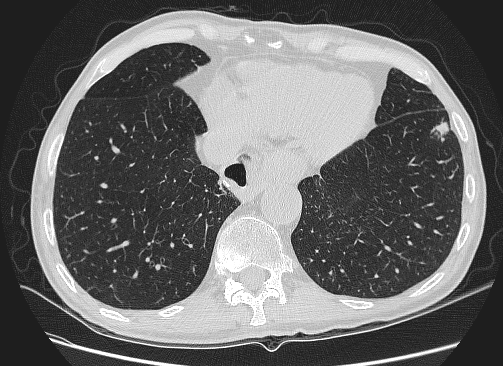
Chest CT, transverse slice at the level of the lower lung zones, lung window (level -450, width 1500 HU).
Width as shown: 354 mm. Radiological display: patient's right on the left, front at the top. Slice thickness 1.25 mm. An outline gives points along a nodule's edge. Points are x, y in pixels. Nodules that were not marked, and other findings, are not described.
On this image: This slice shows a solid nodule of about 14 x 10 mm in the left lower lung, anteriorly. Its outline runs through 447,123 435,127 435,129 438,132 435,133 435,135 437,135 438,138 442,140 442,142 445,140 444,136 447,135 449,131 449,126.